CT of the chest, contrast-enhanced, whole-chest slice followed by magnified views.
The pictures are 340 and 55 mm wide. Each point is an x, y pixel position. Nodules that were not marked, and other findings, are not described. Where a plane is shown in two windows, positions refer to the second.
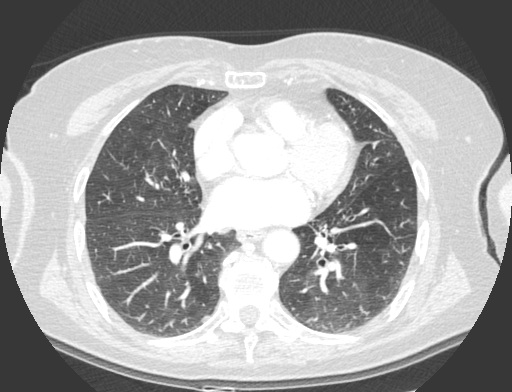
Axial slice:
A nodule is seen in the right lung, posteriorly; it measures about 8 x 4 mm on this slice. Position: (206, 318).
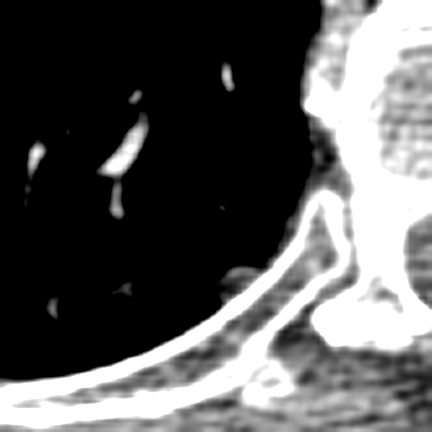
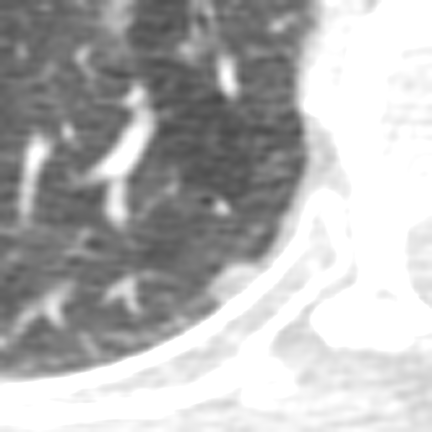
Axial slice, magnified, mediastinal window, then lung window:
Nodule in the right lung, about 8 x 4 mm. Position: (224, 285).
Conclusion: Nodule in the right lung, up to 8 mm on these images.